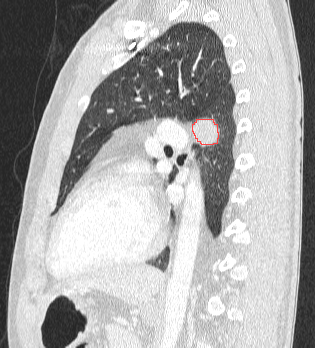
Chest CT with intravenous contrast, sagittal reformatted image, lung window settings.
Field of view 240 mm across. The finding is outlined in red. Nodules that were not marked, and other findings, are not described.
Solid nodule in the mid lung, posteriorly, about 2.2 x 1.8 cm. It is of uniform soft-tissue density and hides the vessels within it.